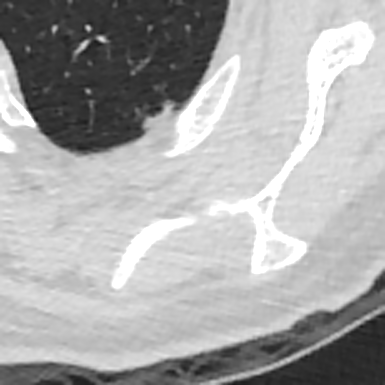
CT of the lungs, series of four magnified axial images, cranial to caudal, lung window settings.
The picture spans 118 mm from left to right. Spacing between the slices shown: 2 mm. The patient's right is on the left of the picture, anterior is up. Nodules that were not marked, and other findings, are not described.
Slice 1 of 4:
There is a nodule in the lung, measuring about 1.4 x 0.4 cm. This slice passes near its upper edge.
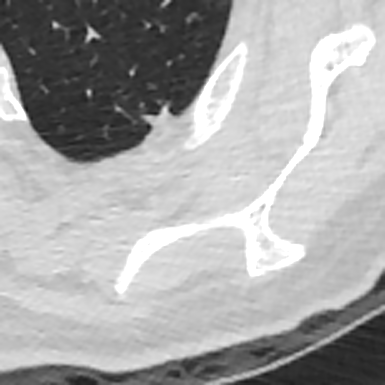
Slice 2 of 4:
A cluster of touching nodules or irregular nodule is seen in the lung; it measures about 1.0 x 0.8 cm on this slice. This slice passes near its upper edge.
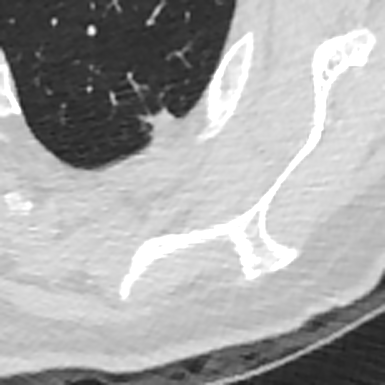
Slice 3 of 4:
This slice shows a cluster of touching nodules or irregular nodule of about 1.2 x 1.0 cm in the lung. It is larger on the slices below.
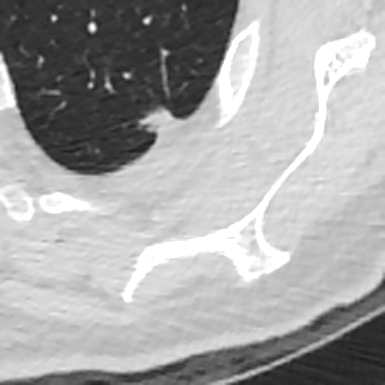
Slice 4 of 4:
Nodule in the lung, about 1.4 x 0.9 cm. It is larger on the slices below.
Summary: Nodule in the lung, up to 1.4 cm on these images.